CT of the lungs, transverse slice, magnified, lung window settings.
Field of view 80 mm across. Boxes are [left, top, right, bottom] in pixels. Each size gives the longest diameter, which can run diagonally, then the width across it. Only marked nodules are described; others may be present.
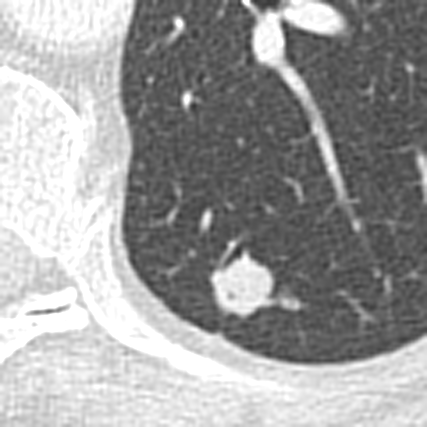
- Findings: There are two pulmonary nodules on this slice. (1) 1.3 x 1.2 cm solid nodule, close to the pleura, within [210, 253, 273, 316]. (2) 0.4 x 0.4 cm solid nodule, subpleural, within [279, 295, 301, 312].
- Impression: Two pulmonary nodules, the largest 1.3 cm on this slice.